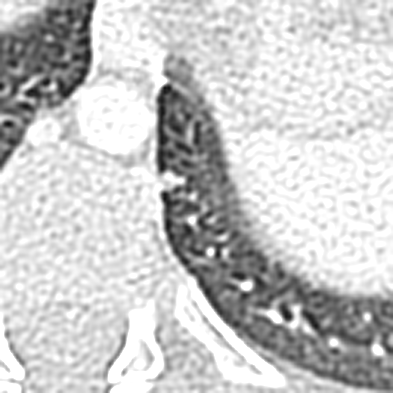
Chest CT, targeted transverse slice, lung window.
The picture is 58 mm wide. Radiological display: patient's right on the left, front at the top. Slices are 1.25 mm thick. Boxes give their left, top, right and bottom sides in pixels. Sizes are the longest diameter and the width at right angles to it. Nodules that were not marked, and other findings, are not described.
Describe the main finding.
Nodule in the lung, about 4 mm.
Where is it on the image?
Position: left=161, top=171, right=184, bottom=191.